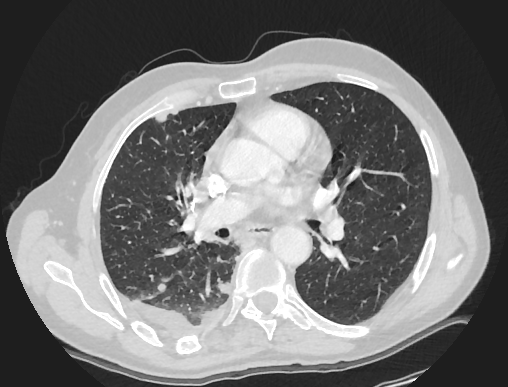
Chest CT, contrast-enhanced, axial image, lung window settings.
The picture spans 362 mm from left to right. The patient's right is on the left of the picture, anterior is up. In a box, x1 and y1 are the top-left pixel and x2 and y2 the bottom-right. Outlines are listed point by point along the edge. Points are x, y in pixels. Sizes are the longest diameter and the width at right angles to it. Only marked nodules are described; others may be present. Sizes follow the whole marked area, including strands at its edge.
This slice shows at least three nodules. (1) 7 mm solid nodule in the right mid lung, posteriorly, within x1=157 y1=283 x2=166 y2=292. (2) Cluster of touching nodules or irregular nodule, 17 x 6 mm, in the right mid zone, anteriorly, abutting the pleura, outline 178,111 162,114 157,116 156,119 159,122 164,122 170,113 175,115 177,114. (3) 10 x 10 mm solid lesion in the right lower lobe, posterior, within x1=217 y1=282 x2=230 y2=294.